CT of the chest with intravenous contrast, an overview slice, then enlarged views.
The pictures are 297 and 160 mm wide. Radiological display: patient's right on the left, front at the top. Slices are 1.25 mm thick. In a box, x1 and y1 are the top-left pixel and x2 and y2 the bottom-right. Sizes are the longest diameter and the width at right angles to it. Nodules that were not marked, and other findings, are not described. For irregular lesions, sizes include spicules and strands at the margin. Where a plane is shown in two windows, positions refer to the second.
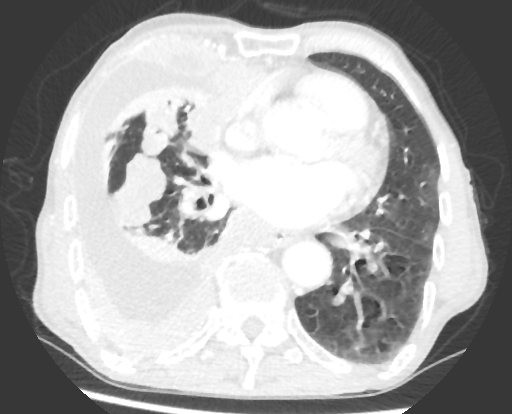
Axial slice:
A solid lesion is seen in the right lower zone; it measures about 8.3 x 3.1 cm on this slice. Its bounding box is x1=112 y1=99 x2=184 y2=234.
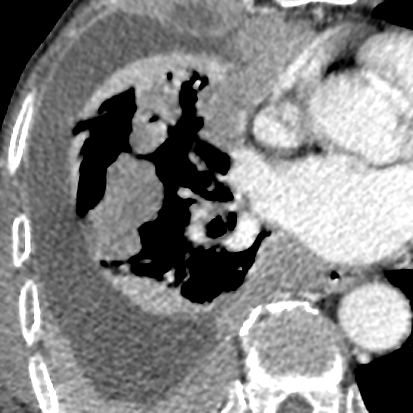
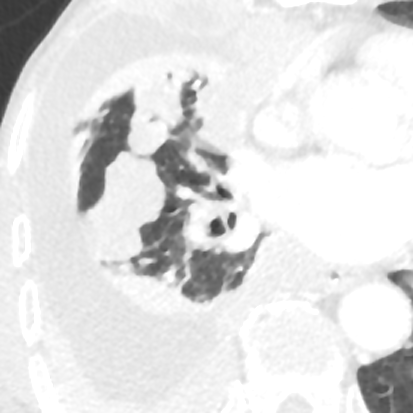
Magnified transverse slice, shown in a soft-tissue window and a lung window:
This slice shows a solid lesion of about 8.3 x 3.1 cm in the lung. It is of soft-tissue attenuation, about 50 HU. Location on the image: x1=84 y1=70 x2=192 y2=273.
IMPRESSION: Solid lesion in the right lower lung, up to 8.3 cm on these images.